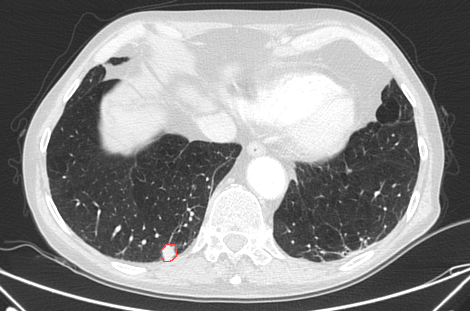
CT of the chest, axial slice at the level of the lower lung zones, lung window (level -550, width 1400 HU).
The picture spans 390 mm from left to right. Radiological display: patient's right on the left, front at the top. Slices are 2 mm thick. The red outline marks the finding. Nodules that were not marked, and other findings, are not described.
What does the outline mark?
This slice shows a solid nodule of about 15 by 12 mm in the right lower lobe, posteriorly.
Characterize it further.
It is of uniform soft-tissue density and hides the vessels within it.